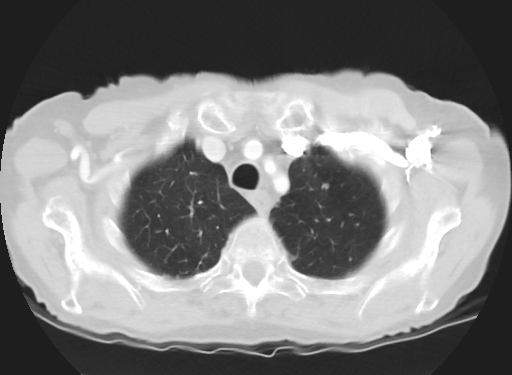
Thoracic CT with intravenous contrast, transverse slice, lung window.
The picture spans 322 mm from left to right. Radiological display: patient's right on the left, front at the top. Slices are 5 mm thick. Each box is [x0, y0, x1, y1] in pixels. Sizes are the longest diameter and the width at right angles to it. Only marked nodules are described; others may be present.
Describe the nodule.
There is a nodule in the apical zone of the left lung, away from the chest wall, measuring about 6 mm.
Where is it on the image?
Location on the image: [321, 183, 329, 190].